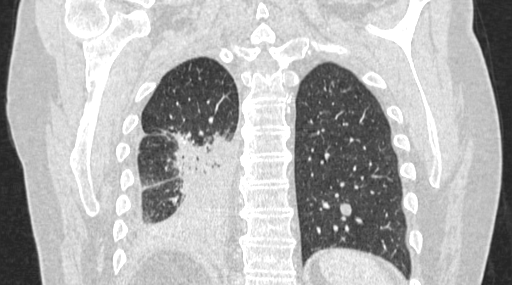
Chest CT with intravenous contrast, coronal reformatted image, lung window settings.
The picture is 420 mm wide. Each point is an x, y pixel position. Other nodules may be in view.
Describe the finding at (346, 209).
Solid nodule in the left lower lobe, about 12 x 10 mm. It is dense throughout, with no ground-glass part.